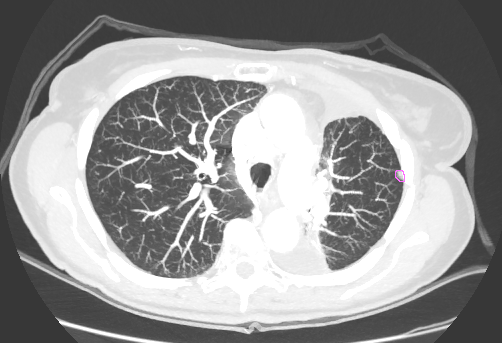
Thoracic CT with intravenous contrast, axial maximum intensity projection, 11 mm slab, lung window settings.
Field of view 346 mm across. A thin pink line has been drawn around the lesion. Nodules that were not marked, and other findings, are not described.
Nodule in the left upper lobe, about 7 by 5 mm.